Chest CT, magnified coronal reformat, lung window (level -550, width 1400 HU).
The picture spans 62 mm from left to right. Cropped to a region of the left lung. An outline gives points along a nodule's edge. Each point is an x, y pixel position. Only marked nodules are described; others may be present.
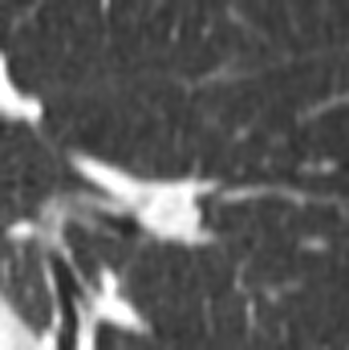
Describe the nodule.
Solid nodule in the left lung, about 11 x 9 mm.
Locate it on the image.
Outline: 192,186 166,186 139,213 145,227 161,236 192,230 202,217.